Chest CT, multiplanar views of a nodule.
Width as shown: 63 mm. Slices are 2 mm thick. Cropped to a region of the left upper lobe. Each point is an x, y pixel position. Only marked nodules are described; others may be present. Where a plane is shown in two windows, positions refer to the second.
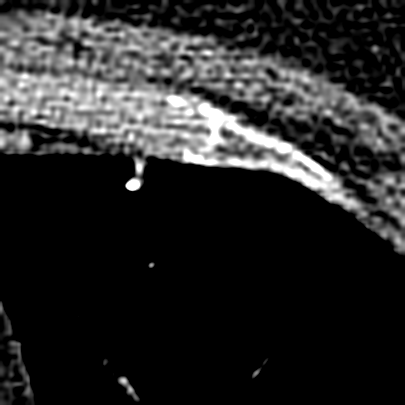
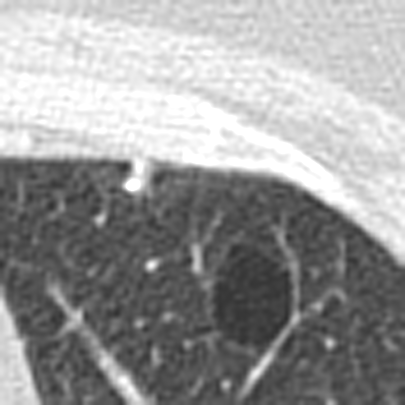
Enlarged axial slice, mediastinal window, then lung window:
There is a nodule in the left upper lobe, in contact with the chest wall pleura, measuring about 6 by 4 mm. Position: (144, 177).
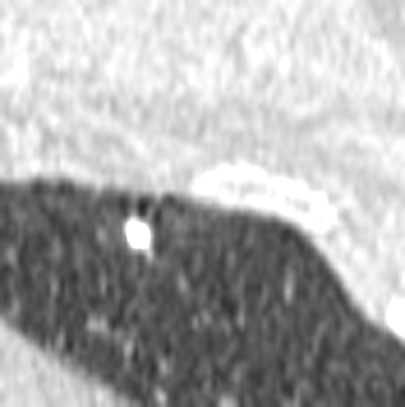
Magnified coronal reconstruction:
A nodule is seen in the left upper lobe; it measures about 6 mm on this plane. Position: (142, 238).
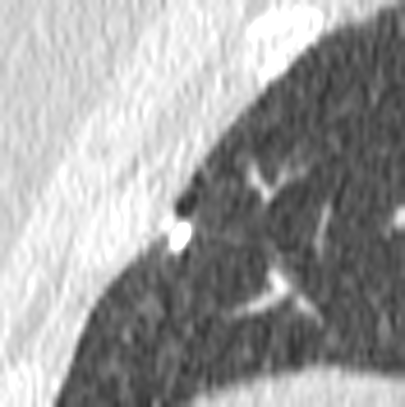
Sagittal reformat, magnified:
This plane shows a nodule of about 6 mm in the left upper lobe. Position: (183, 231).
Summary: Nodule in the left upper lobe. It measures 6 by 4 mm on its widest slice and 6 mm from top to bottom, volume about 81 mm³.